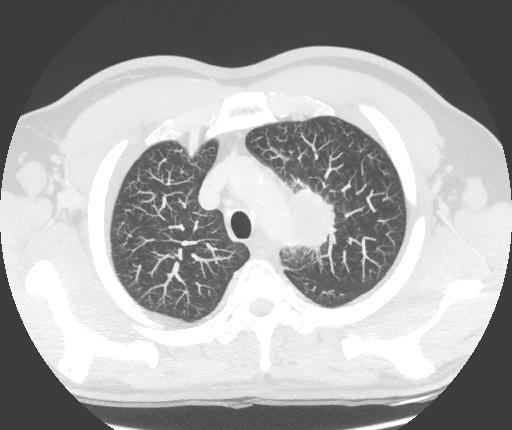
CT of the chest with intravenous contrast, 11 mm axial MIP, lung window.
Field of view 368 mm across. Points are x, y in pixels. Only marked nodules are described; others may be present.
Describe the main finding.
This projection shows a lobulated or irregular solid mass of about 50 x 47 mm in the upper zone of the left lung.
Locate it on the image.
It lies at (311, 220).